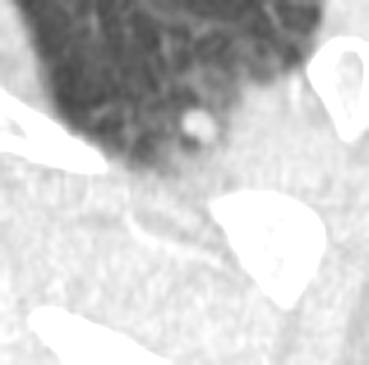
CT of the chest, coronal reformat, magnified, lung window (level -600, width 1500 HU).
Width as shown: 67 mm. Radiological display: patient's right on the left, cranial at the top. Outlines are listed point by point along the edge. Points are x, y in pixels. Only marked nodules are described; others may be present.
On this image: Solid nodule in the lung, about 7 by 5 mm. It is of uniform soft-tissue density and hides the vessels within it. Its outline runs through 184,118 190,132 219,127 208,111 192,111.
Impression: Solid nodule in the lung, mean diameter 6 mm.